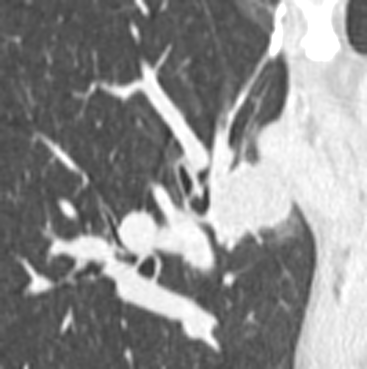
CT of the chest, magnified coronal reconstruction, lung window settings.
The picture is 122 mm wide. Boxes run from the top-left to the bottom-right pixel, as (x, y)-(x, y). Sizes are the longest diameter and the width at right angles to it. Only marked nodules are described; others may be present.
{"findings": "There is a solid mass in the lung, measuring about 3.3 x 2.8 cm.", "appearance": "It is of uniform soft-tissue density and hides the vessels within it.", "position": "(208, 165)-(291, 239).", "impression": "Solid mass in the lung, 3.3 cm."}